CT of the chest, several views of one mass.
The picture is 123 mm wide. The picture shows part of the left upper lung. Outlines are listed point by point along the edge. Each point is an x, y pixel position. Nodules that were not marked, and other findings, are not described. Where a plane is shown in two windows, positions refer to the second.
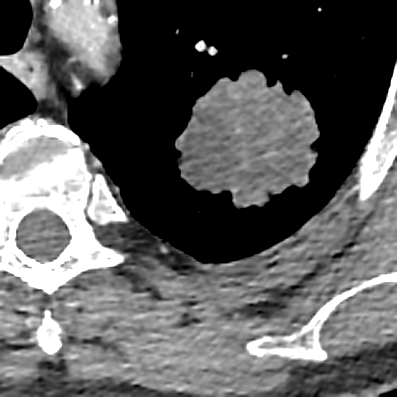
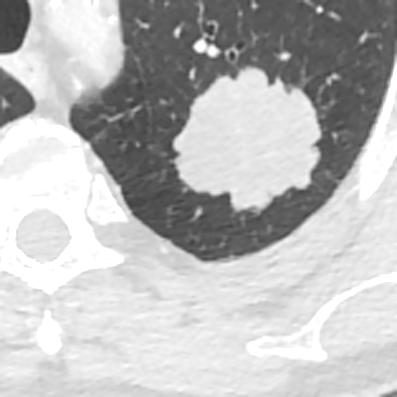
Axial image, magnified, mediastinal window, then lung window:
Solid mass in the left upper lung, subpleural, about 46 x 42 mm. It is of soft-tissue attenuation, about 50 HU. Distance to the pleura is about 8 mm. Outline: 220,79 197,100 175,145 189,184 214,194 229,189 236,206 261,206 269,192 307,183 318,126 299,91 288,95 279,81 269,88 259,71.
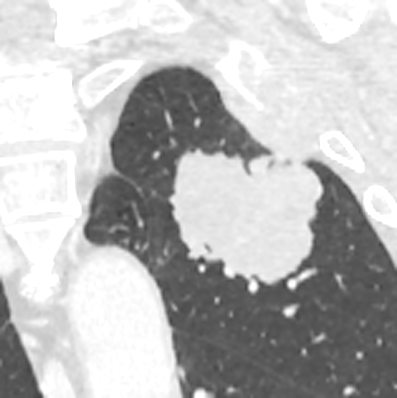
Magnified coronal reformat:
At this level it is about 48 x 45 mm. Outline: 187,156 173,203 191,253 267,281 292,270 310,243 317,175 301,165 269,171 252,162 246,171 222,155.
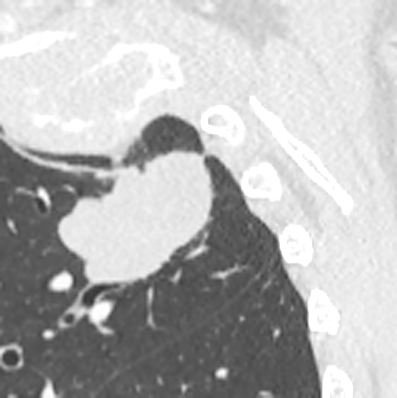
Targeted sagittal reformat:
The mass measures about 50 x 33 mm here. Outline: 199,155 174,152 146,171 123,168 101,202 79,202 61,234 87,259 88,274 140,277 195,233 209,206.
Impression: Solid mass in the left upper zone. It is 46 x 42 mm at its widest and spans 46 mm craniocaudally.